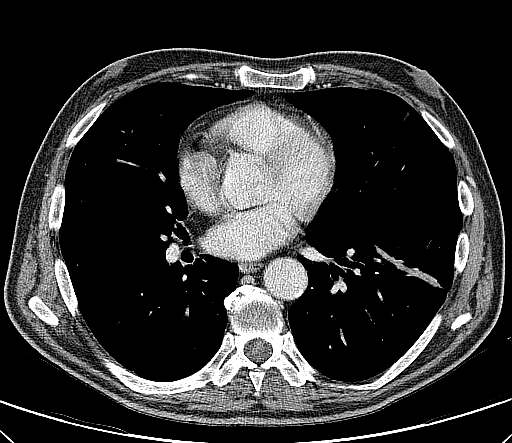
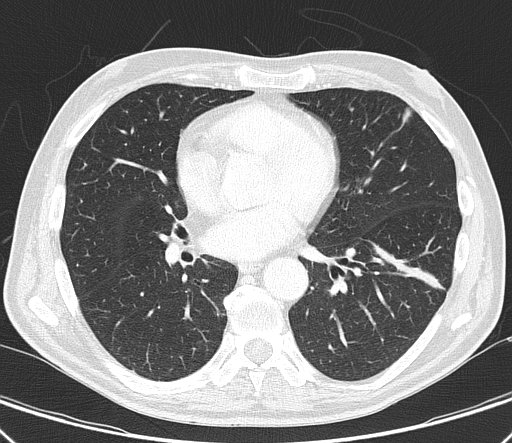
CT of the lungs, transverse slice, shown in a soft-tissue window and a lung window.
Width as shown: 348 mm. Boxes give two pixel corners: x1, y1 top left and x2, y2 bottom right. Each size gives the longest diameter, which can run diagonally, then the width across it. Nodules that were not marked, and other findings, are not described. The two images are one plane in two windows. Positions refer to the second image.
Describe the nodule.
There is an elongated solid lung nodule in the left lung, anteriorly, measuring about 12 x 5 mm.
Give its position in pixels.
It lies within x1=403 y1=107 x2=410 y2=123.